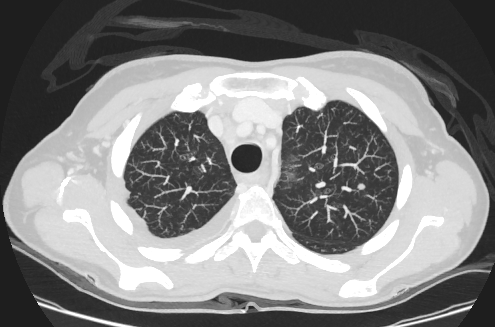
CT of the chest, axial MIP over 8 mm, lung window settings.
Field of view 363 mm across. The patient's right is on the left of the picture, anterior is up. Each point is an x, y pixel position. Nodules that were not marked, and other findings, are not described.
- Findings: There is a solid pulmonary nodule in the left upper lobe, measuring about 6 mm.
- Position: (361, 186).